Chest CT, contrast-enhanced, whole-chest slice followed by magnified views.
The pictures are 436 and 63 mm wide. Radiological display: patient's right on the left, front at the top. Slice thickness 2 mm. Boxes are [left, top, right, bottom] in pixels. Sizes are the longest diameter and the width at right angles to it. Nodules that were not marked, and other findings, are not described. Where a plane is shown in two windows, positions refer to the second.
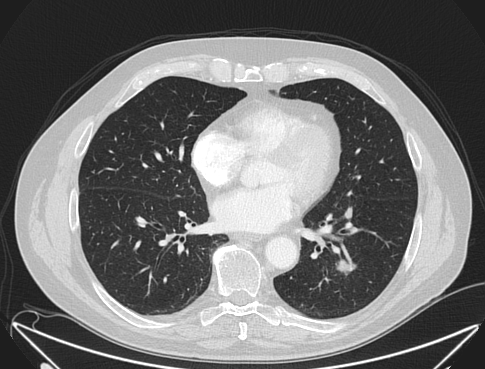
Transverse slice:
There are two pulmonary nodules on this slice. (1) 13 by 11 mm solid lung nodule in the lower zone of the left lung, posterior, within [336, 260, 350, 272]. (2) Solid lung nodule, 13 by 8 mm, in the lower zone of the left lung, away from the chest wall, within [344, 207, 352, 220].
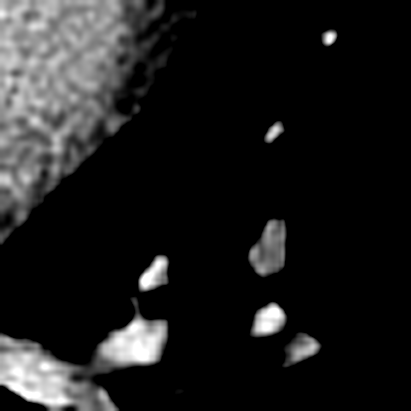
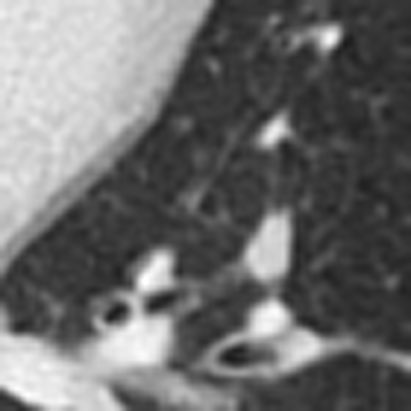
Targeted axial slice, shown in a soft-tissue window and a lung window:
This slice shows an oval solid lung nodule of about 13 by 8 mm in the left lower lung, surrounded by aerated lung. Location on the image: [241, 211, 293, 290].
Summary: These slices show multiple nodules in the left lung.